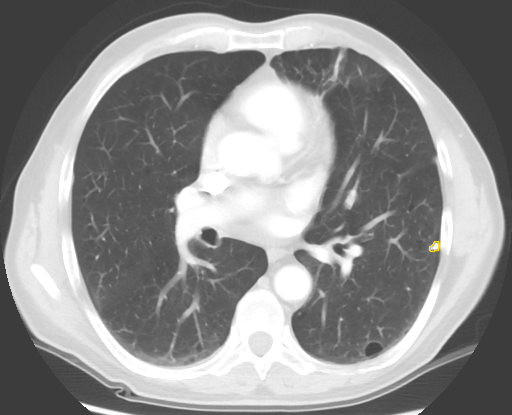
Chest CT, axial slice through the mid lungs, lung window (level -600, width 1600 HU).
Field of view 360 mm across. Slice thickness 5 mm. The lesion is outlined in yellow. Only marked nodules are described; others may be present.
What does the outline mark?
A solid pulmonary nodule is seen in the mid zone of the left lung, against the costal pleura; it measures about 0.7 x 0.5 cm on this slice.